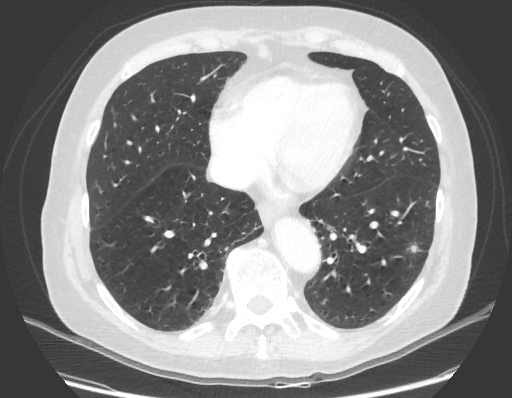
Chest CT, axial slice, lung window settings.
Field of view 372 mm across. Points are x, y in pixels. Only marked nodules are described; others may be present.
A solid nodule is seen in the lower zone of the left lung; it measures about 7 mm on this slice. This slice passes near its lower edge. It lies at (414, 248).